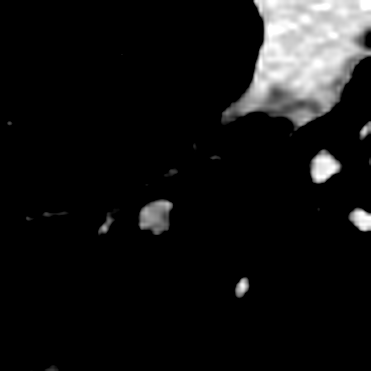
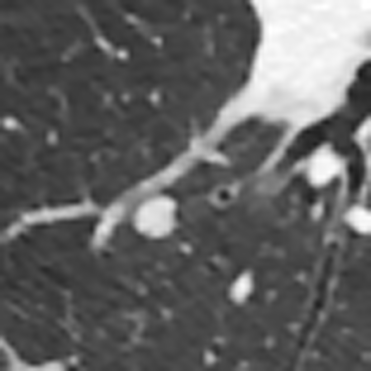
Chest CT, targeted axial image, shown in a soft-tissue window and a lung window.
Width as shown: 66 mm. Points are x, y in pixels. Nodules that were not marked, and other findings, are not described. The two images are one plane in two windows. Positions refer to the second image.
A solid nodule is seen in the lung, away from the chest wall; it measures about 8 mm on this slice. Position: (158, 220).